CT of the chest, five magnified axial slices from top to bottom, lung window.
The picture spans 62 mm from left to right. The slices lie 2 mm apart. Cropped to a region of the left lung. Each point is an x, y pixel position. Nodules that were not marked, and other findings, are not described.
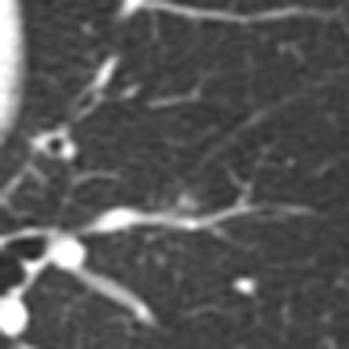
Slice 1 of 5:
Solid pulmonary nodule in the left lung, about 0.5 x 0.4 cm. It is larger on the slices below. Position: (188, 201).
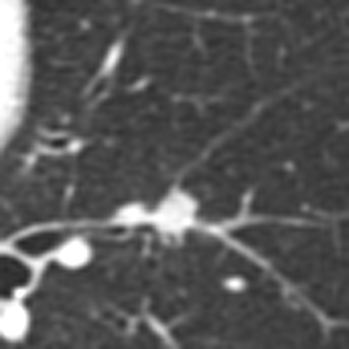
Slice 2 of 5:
The pulmonary nodule measures about 1.0 x 0.9 cm here. It lies at (175, 217).
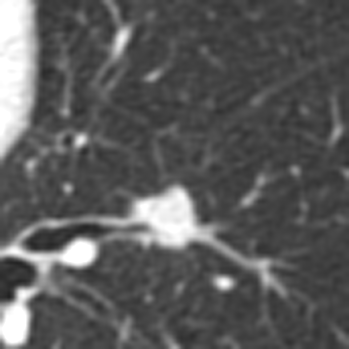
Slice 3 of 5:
At this level it is about 1.1 x 0.9 cm.
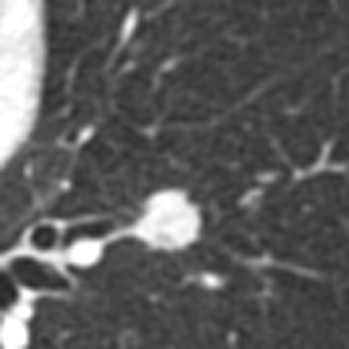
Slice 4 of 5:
About 1.3 x 1.2 cm here.
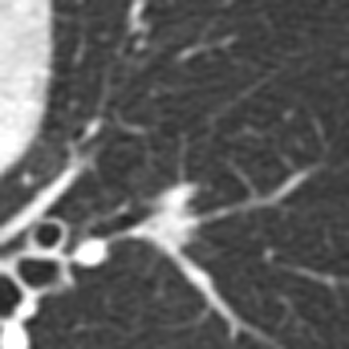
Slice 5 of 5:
The pulmonary nodule measures about 1.0 x 0.9 cm here. Position: (170, 228).
IMPRESSION: Solid pulmonary nodule in the left lung. It measures 1.3 x 1.2 cm on its widest slice and 10 mm from top to bottom, volume about 630 mm³.